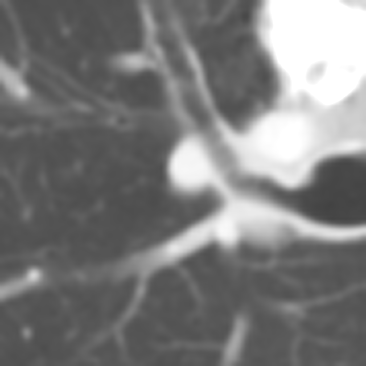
CT of the lungs, enlarged transverse slice, lung window settings.
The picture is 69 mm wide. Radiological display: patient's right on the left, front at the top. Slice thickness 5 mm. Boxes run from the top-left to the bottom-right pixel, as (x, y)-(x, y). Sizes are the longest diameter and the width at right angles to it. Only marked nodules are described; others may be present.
On this image: This slice shows a solid lesion of about 1.1 x 0.8 cm in the lung. Location on the image: (239, 218)-(295, 254).